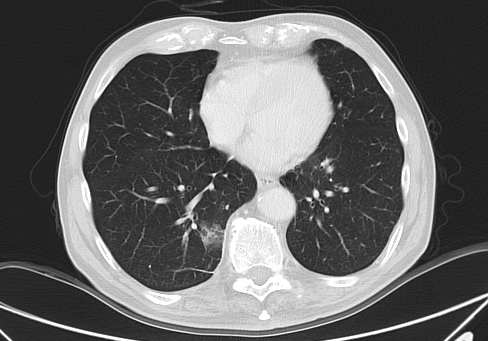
Thoracic CT, contrast-enhanced, axial slice, lung window (level -450, width 1500 HU).
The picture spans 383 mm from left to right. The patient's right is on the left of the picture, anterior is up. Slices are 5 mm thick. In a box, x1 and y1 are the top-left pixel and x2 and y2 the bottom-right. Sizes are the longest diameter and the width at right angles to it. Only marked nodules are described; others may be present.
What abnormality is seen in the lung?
A nodule is seen in the right lower lung, posterior; it measures about 2.1 x 1.7 cm on this slice.
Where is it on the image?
Location on the image: x1=202 y1=223 x2=223 y2=246.